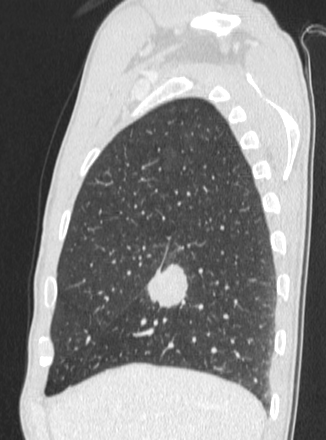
Thoracic CT, sagittal reconstruction, lung window settings.
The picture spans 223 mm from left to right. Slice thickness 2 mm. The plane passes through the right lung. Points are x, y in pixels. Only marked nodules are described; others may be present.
There is a solid mass in the right lung, measuring about 32 x 28 mm. It is dense throughout, with no ground-glass part. Position: (169, 287).